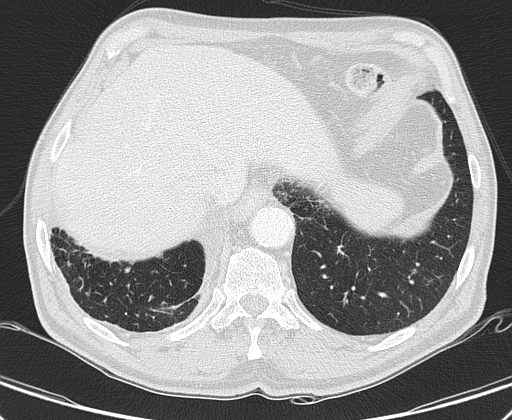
Thoracic CT with intravenous contrast, transverse slice, lung window (level -500, width 1500 HU).
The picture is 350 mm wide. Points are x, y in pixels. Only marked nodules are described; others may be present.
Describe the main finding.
This slice shows a pulmonary nodule of about 4 mm in the left basal zone, posterior.
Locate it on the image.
Location on the image: (414, 272).